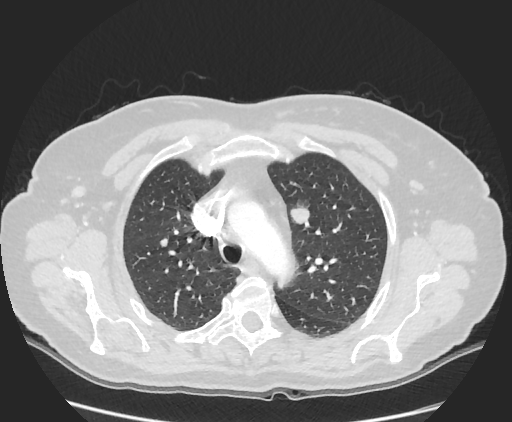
Thoracic CT, axial slice, lung window settings.
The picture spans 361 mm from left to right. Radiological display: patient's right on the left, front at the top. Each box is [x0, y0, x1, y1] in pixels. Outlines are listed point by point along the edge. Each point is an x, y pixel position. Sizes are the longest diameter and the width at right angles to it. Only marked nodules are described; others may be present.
This slice shows two pulmonary nodules. (1) 6 mm nodule in the upper zone of the right lung, within [161, 239, 167, 247]. (2) Solid nodule, 13 by 12 mm, in the left upper lobe, outline 292,210 291,216 299,224 303,223 308,218 309,213 306,209.